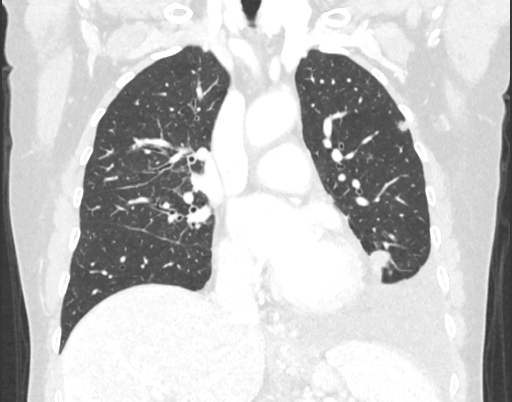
CT of the lungs, coronal reformat, lung window.
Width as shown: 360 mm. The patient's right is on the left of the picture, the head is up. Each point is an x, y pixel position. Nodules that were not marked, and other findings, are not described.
Solid nodule in the left lung, about 8 by 6 mm. It lies at (404, 127).